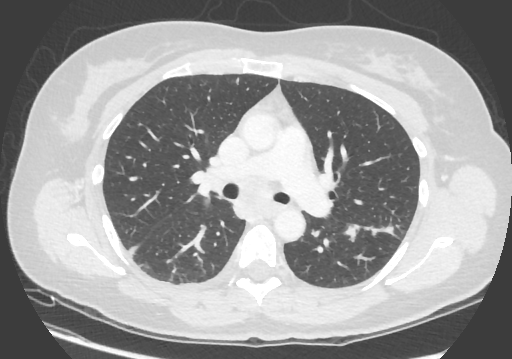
CT of the chest, axial slice, lung window settings.
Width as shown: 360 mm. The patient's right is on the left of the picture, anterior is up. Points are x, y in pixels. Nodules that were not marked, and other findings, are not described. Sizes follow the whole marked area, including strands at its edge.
FINDINGS: At least two lesions are seen on this slice. (1) Nodule, 9 by 5 mm, in the right lung, posterior, at (132, 251). (2) Group of merging nodules or irregular mass, 34 by 12 mm, in the left lung, subpleural, at (351, 232).
IMPRESSION: Multiple pulmonary lesions in both lungs, up to 34 mm here.